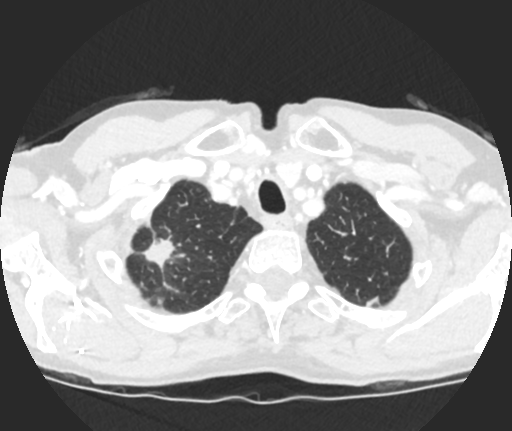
CT of the lungs with intravenous contrast, series of seven axial images, cranial to caudal, lung window settings.
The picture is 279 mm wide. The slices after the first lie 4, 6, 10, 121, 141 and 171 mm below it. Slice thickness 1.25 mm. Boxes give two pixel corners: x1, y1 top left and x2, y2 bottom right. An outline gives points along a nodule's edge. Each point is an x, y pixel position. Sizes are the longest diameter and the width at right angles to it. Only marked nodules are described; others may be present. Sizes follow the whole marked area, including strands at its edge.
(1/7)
There is a solid nodule in the apical zone of the right lung, measuring about 15 by 14 mm. It lies within x1=145 y1=240 x2=172 y2=266.
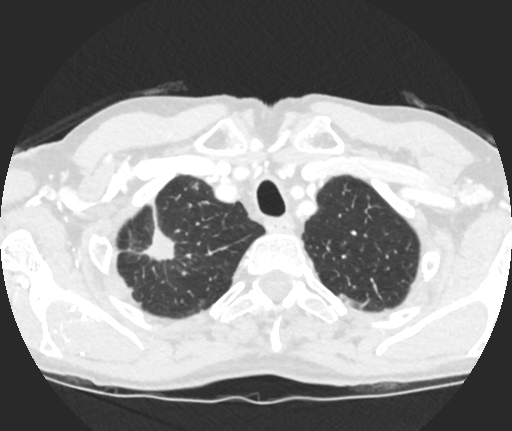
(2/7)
A solid nodule is seen in the right apical lung; it measures about 19 by 17 mm on this slice. Position: x1=143 y1=229 x2=173 y2=260.
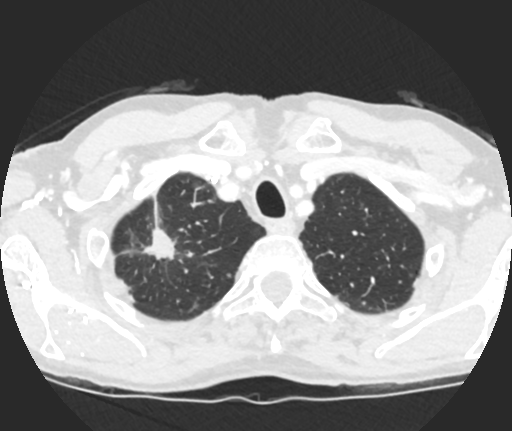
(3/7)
This slice shows a solid nodule of about 18 by 17 mm in the apical zone of the right lung. Position: x1=143 y1=228 x2=174 y2=259.
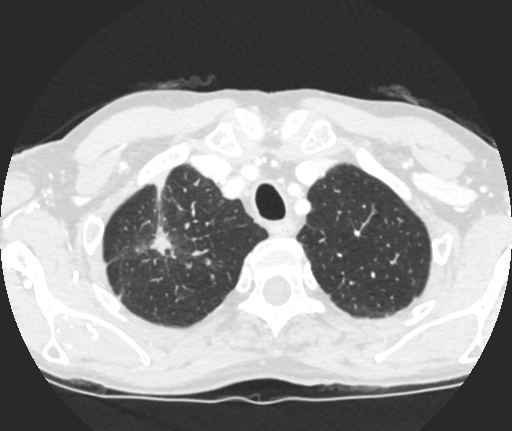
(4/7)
Solid nodule in the right apical zone, about 11 by 10 mm. Its bounding box is x1=152 y1=233 x2=169 y2=253.
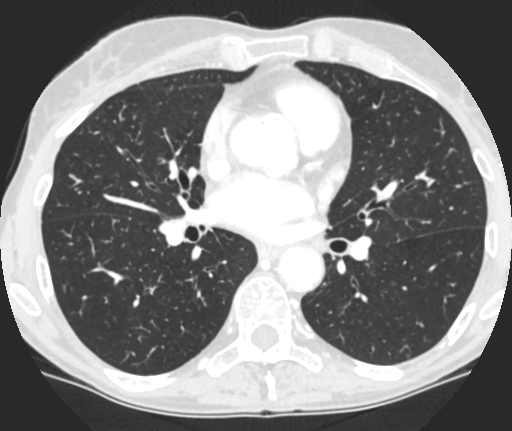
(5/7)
No nodule is marked on this slice.
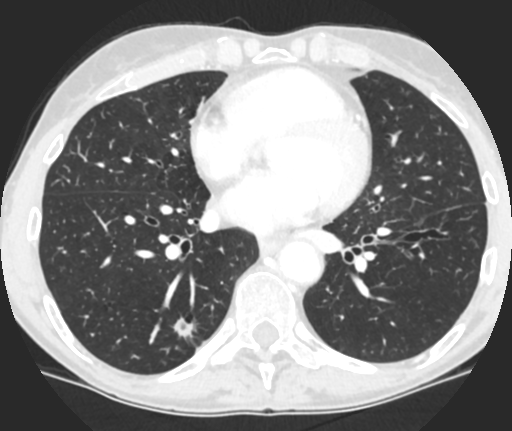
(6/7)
This slice shows a solid nodule of about 11 by 10 mm in the right lung, posteriorly. It is of uniform soft-tissue density and hides the vessels within it. Its outline runs through 181,317 177,321 175,328 178,334 187,336 192,330 192,324 185,323.
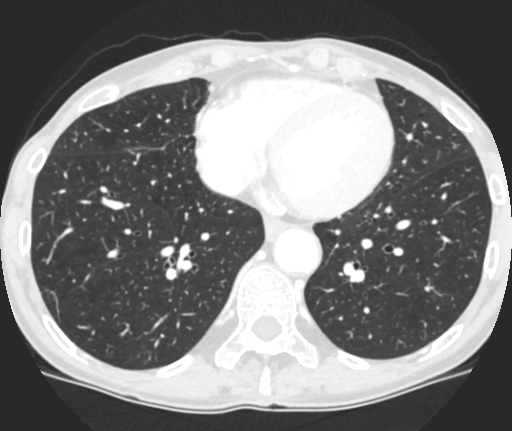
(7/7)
No nodule is marked on this slice.
IMPRESSION: These slices show two nodules in the right lung.